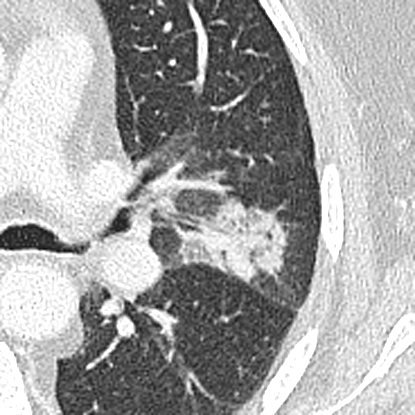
Chest CT, enlarged axial slice, lung window settings.
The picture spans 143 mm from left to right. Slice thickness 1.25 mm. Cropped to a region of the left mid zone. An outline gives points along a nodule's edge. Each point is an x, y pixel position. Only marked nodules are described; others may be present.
{"findings": "Solid lung mass in the mid zone of the left lung, about 41 x 30 mm.", "position": "(174, 226) (181, 265) (216, 267) (247, 288) (259, 276) (276, 276) (290, 246) (275, 214) (246, 207) (237, 198) (215, 216) (201, 217) (194, 228)."}